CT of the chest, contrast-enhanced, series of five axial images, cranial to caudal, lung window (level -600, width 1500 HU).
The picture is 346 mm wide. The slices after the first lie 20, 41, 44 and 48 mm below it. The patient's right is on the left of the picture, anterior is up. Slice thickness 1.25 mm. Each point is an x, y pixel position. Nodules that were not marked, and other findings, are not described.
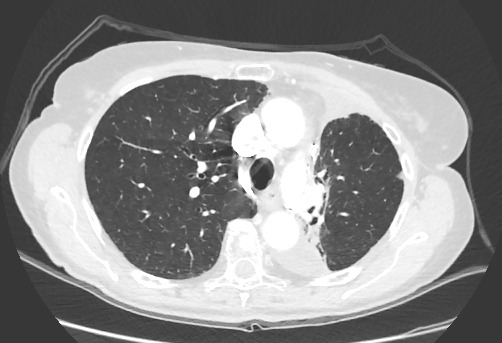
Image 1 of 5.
This slice shows a pulmonary nodule of about 6 mm in the left upper lobe, abutting the pleura. Location on the image: (401, 177).
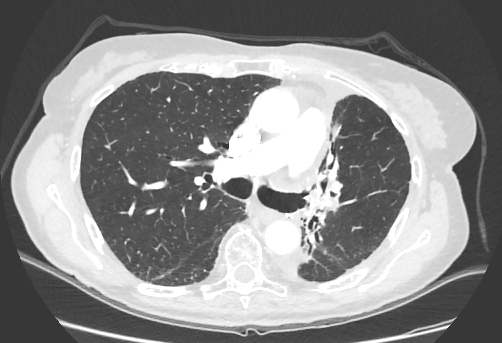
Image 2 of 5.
This slice shows a pulmonary nodule of about 4 mm in the left lung, posterior, surrounded by aerated lung. It lies at (325, 252).
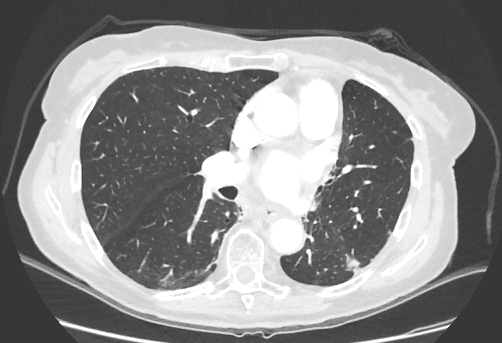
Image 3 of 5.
This slice shows two pulmonary nodules. (1) 12 x 11 mm solid pulmonary nodule in the left mid zone, posteriorly, peripheral, at (351, 263). (2) Pulmonary nodule, 3 mm, in the left mid lung, posteriorly, at (389, 232).
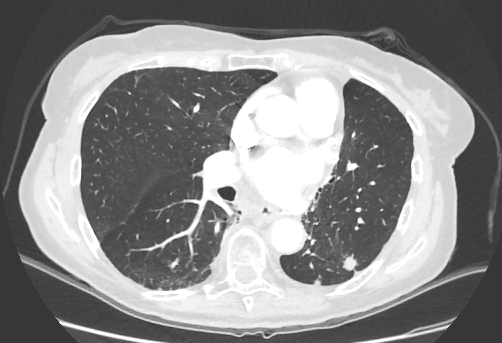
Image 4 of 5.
This slice shows two pulmonary nodules. (1) 6 x 4 mm pulmonary nodule in the left mid lung, posteriorly, abutting the pleura, at (317, 282). (2) 12 x 10 mm solid pulmonary nodule in the mid zone of the left lung, posterior, peripheral, at (349, 265).
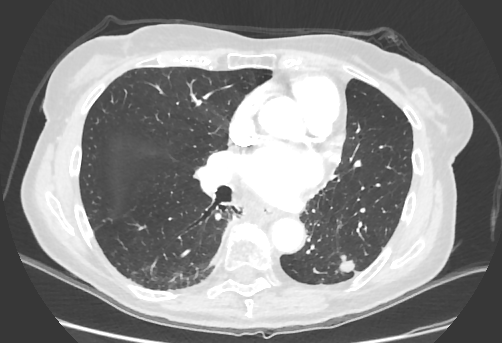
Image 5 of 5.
A cluster of touching nodules or irregular nodule is seen in the left mid zone, posteriorly, close to the pleura; it measures about 14 x 12 mm on this slice. It lies at (346, 266).
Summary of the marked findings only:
Multiple pulmonary nodules in the left lung.